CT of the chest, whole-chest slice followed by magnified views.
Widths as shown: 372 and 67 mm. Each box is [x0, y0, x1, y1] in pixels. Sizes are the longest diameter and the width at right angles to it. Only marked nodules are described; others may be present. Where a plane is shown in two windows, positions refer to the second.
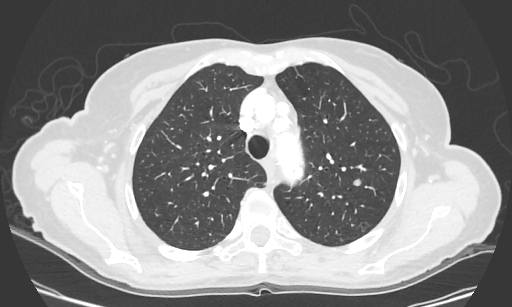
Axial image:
Solid nodule in the left upper lobe, away from the chest wall, about 7 x 5 mm. It lies within [352, 179, 360, 185].
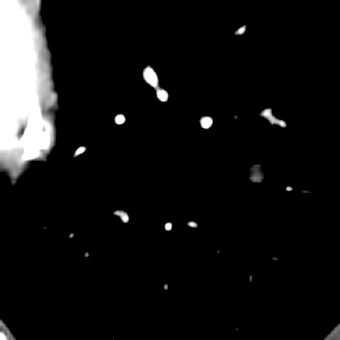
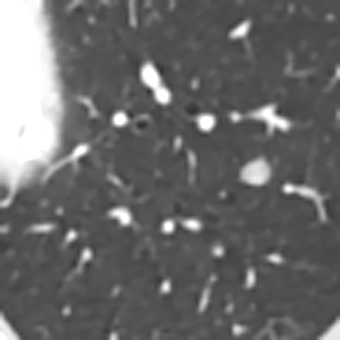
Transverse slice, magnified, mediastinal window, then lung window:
This slice shows a solid nodule of about 7 x 5 mm in the lung, away from the chest wall. Its bounding box is [237, 159, 269, 184].
Conclusion: Solid nodule in the left upper lobe, up to 7 mm on these images.